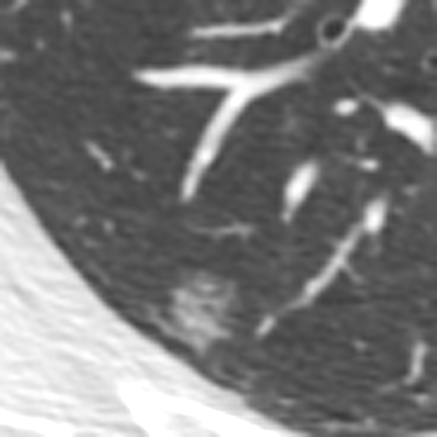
Thoracic CT, series of four enlarged axial images, cranial to caudal, lung window (level -600, width 1500 HU).
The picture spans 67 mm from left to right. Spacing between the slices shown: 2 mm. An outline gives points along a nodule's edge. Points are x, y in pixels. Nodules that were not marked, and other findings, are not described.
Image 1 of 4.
A subsolid nodule is seen in the lung, subpleural; it measures about 12 x 9 mm on this slice. It is mainly of ground-glass density. Its edge follows (197, 271) (181, 287) (176, 315) (187, 331) (218, 346) (231, 339) (223, 320) (232, 294) (212, 272).
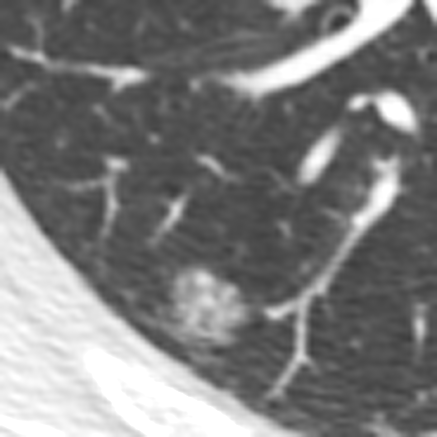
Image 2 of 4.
A subsolid nodule is seen in the lung, subpleural; it measures about 13 x 9 mm on this slice. Outline: (178, 281) (176, 310) (182, 322) (215, 345) (235, 345) (237, 330) (246, 324) (240, 295) (206, 276).
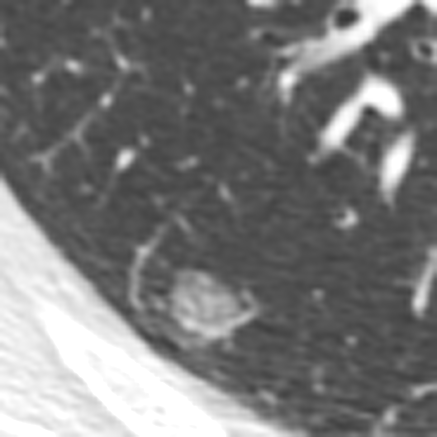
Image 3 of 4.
A subsolid nodule is seen in the lung, close to the pleura; it measures about 13 x 9 mm on this slice. Its outline runs through (183, 271) (176, 292) (181, 325) (215, 345) (231, 340) (244, 326) (236, 296) (211, 276).
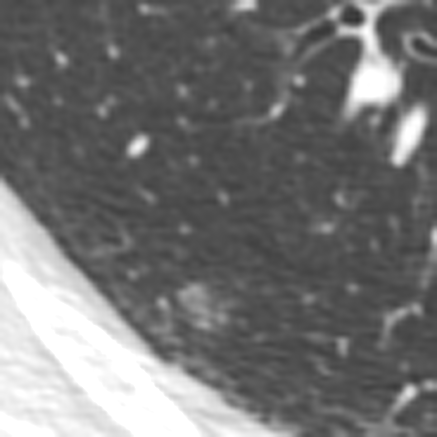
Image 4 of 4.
Subsolid nodule in the lung, about 8 x 6 mm. It is larger on the slices above. Its edge follows (188, 290) (181, 306) (190, 324) (216, 331) (222, 306) (205, 285).
Conclusion: Subsolid nodule in the lung. It has a volume of about 570 mm³ and a craniocaudal extent of 8 mm.